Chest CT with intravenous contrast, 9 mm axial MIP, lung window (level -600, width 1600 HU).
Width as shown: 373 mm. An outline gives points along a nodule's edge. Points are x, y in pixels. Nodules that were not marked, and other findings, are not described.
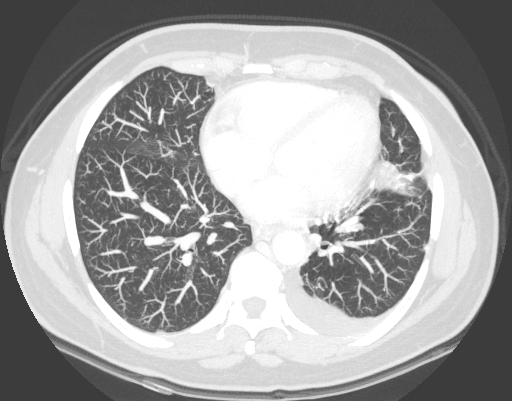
- Findings: An irregular solid lesion is seen in the left lower lung; it measures about 40 x 24 mm on this projection.
- Position: Its outline runs through 375,165 368,180 371,191 383,193 389,190 394,194 411,197 417,196 415,192 421,190 403,181 405,175 398,173 396,166 388,161 379,161.
- Impression: 40 mm solid lesion in the lower zone of the left lung.